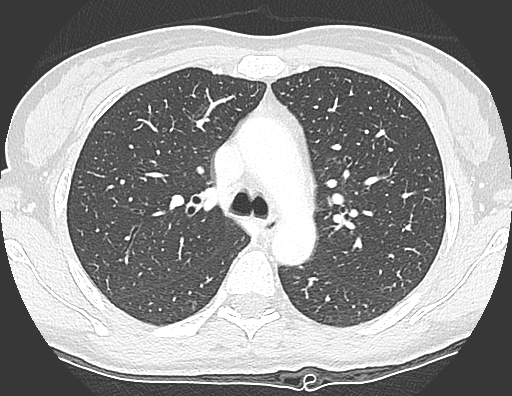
CT of the lungs with intravenous contrast, an overview slice, then enlarged views.
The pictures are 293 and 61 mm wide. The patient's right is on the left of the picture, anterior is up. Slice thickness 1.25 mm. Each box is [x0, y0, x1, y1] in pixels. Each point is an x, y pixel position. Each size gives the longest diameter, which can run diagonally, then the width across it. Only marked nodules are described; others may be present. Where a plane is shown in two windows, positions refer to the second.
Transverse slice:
Nodule in the right lung, surrounded by aerated lung, about 0.4 x 0.3 cm. Location on the image: (123, 181).
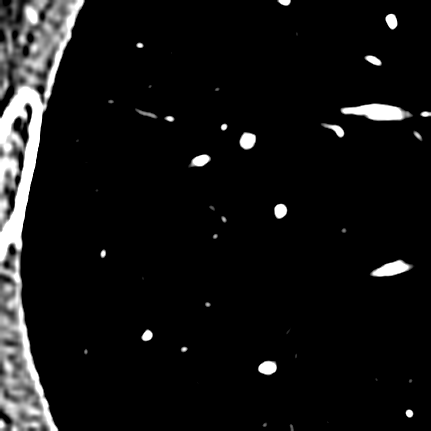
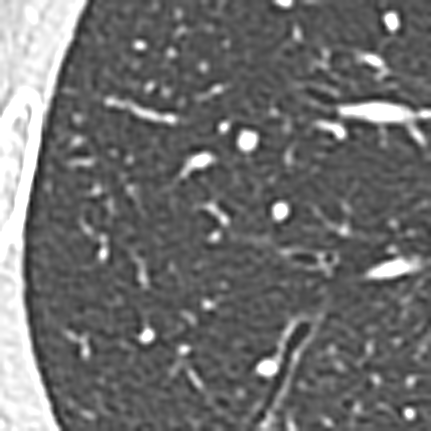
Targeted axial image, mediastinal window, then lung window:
Nodule in the lung, surrounded by aerated lung, about 0.4 x 0.3 cm. It lies within [238, 129, 261, 152].
Summary: Nodule in the right lung. It measures 0.4 x 0.3 cm on its widest slice and 4 mm from top to bottom, volume about 32 mm³.